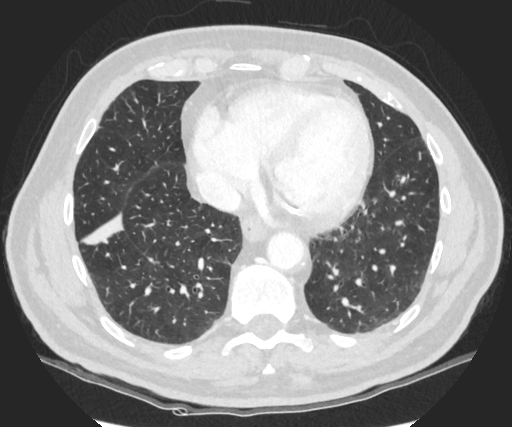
Chest CT, contrast-enhanced, transverse slice, lung window settings.
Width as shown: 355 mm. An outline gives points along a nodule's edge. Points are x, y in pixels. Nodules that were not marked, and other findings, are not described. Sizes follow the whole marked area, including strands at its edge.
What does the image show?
This slice shows an irregular mass or group of merging nodules of about 31 x 11 mm in the lower zone of the right lung.
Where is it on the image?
Outline: 120,215 83,240 87,243 95,243 100,240 107,242 105,239 107,236 114,231 122,229 120,223.